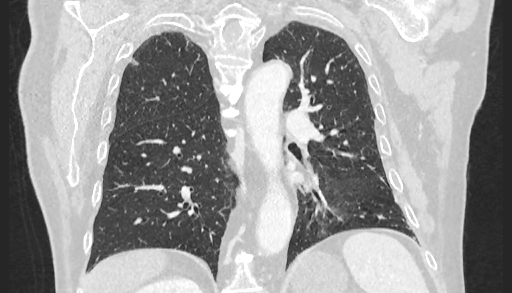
Thoracic CT, contrast-enhanced, coronal reformat, lung window.
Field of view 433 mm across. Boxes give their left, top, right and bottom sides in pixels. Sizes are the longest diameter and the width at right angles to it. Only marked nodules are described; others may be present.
Description: There is a nodule in the right upper lung, measuring about 7 by 3 mm. Location on the image: left=131, top=59, right=138, bottom=64.
Conclusion: Upper zone of the right lung: nodule, 7 mm.